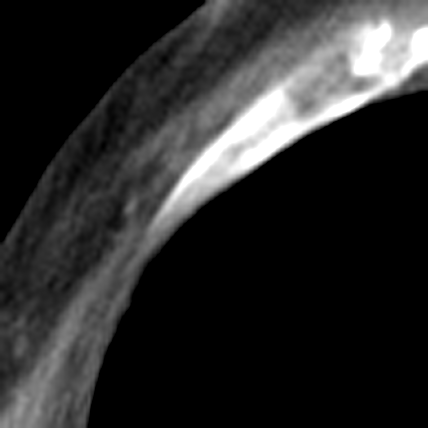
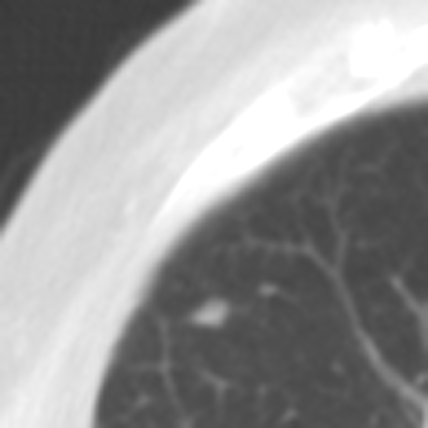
CT of the chest, axial slice, magnified, mediastinal window, then lung window.
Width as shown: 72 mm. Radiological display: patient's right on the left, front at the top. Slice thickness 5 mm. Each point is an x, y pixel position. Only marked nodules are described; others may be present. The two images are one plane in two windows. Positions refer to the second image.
- Findings: This slice shows a nodule of about 0.6 x 0.5 cm in the lung, peripheral.
- Appearance: It lies about 10 mm from the chest wall pleura.
- Position: (218, 319).